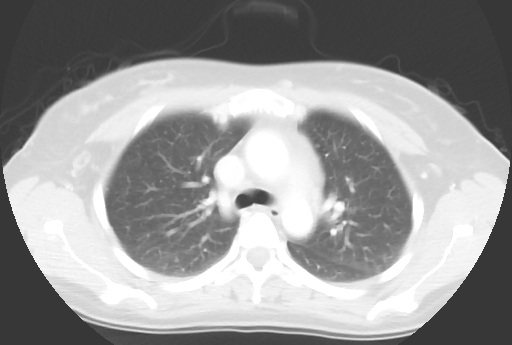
Thoracic CT, transverse slice, lung window settings.
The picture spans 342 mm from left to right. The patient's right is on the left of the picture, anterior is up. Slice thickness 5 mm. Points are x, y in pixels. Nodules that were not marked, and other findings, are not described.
- Findings: This slice shows a nodule of about 4 mm in the left lung, anterior.
- Position: (317, 145).